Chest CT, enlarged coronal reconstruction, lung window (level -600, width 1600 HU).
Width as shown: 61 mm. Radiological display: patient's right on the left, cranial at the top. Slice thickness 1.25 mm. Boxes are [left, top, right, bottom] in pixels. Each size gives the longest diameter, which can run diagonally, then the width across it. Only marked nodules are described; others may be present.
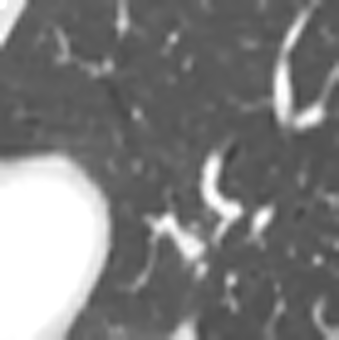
This plane shows a solid lesion of about 9 by 5 mm in the lung. It is dense throughout, with no ground-glass part. Its bounding box is [165, 222, 207, 263].